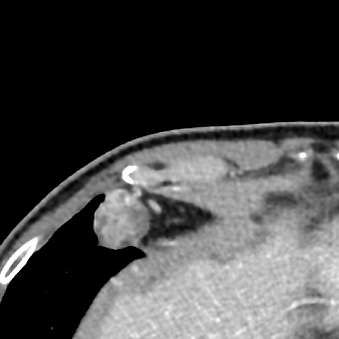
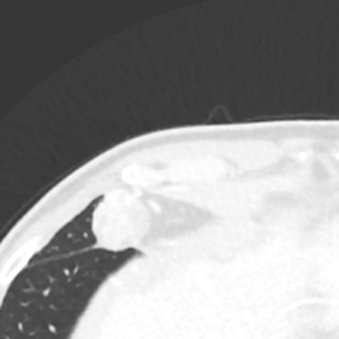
Chest CT, several views of one nodule.
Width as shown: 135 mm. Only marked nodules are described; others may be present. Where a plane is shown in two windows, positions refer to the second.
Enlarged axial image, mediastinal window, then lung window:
Solid nodule in the lung, about 26 x 23 mm. It is dense throughout, with no ground-glass part. On the soft-tissue window it remains visible, about 80 HU.
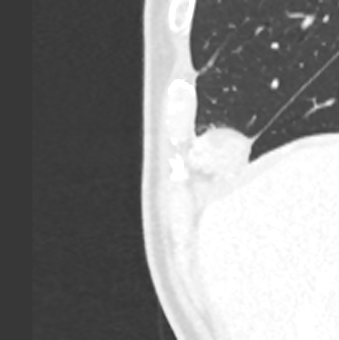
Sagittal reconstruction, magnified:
This plane shows a solid nodule of about 25 x 20 mm in the lung.
IMPRESSION: Solid nodule in the lung. It is 26 x 23 mm at its widest and spans 19 mm craniocaudally.